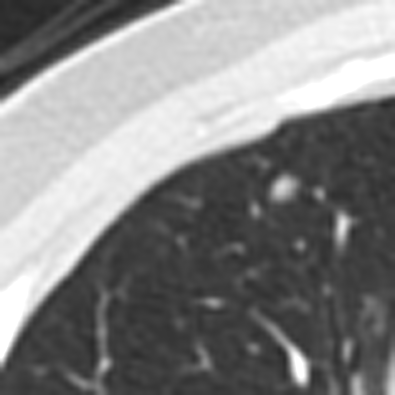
CT of the chest, axial slice, magnified, lung window (level -550, width 1400 HU).
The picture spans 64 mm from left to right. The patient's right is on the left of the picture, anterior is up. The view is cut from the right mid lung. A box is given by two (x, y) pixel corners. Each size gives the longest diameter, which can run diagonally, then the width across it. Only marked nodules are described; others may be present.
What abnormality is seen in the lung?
This slice shows a pulmonary nodule of about 0.5 x 0.4 cm in the right mid lung.
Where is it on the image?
Its bounding box is (269, 177)-(298, 202).